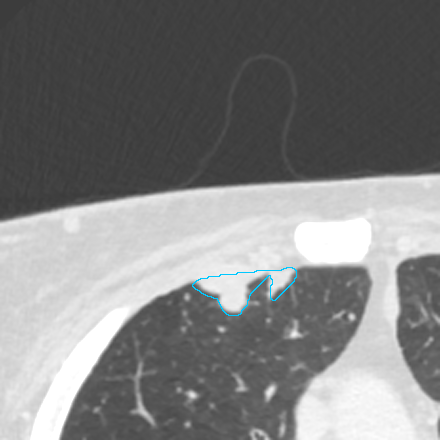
CT of the chest, magnified axial slice, lung window settings.
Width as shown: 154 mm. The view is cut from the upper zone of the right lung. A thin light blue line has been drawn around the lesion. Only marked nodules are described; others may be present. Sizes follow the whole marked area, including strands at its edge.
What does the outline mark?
An irregular mass or group of merging nodules is seen in the upper zone of the right lung, in contact with the chest wall pleura; it measures about 35 by 14 mm on this slice.